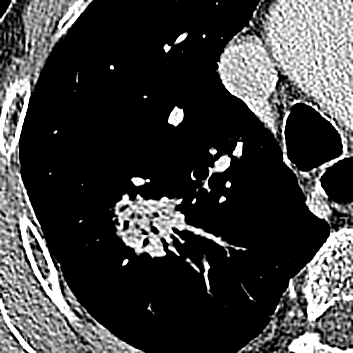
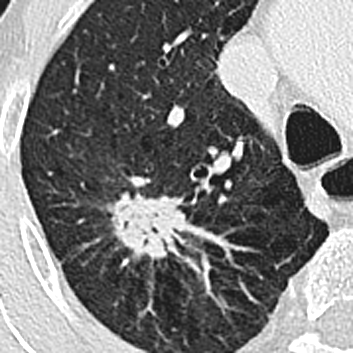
CT of the chest, targeted axial image, shown in a soft-tissue window and a lung window.
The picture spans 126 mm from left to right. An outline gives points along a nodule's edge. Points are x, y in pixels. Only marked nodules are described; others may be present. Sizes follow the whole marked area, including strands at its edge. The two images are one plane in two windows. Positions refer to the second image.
Findings: There is an irregular solid nodule in the lung, away from the chest wall, measuring about 2.9 x 2.6 cm. Its edge follows (124, 194) (113, 217) (123, 242) (139, 255) (165, 254) (164, 238) (178, 255) (171, 229) (190, 229) (175, 210) (182, 198) (138, 194) (131, 201).
Summary: Solid nodule in the lung, 2.9 cm.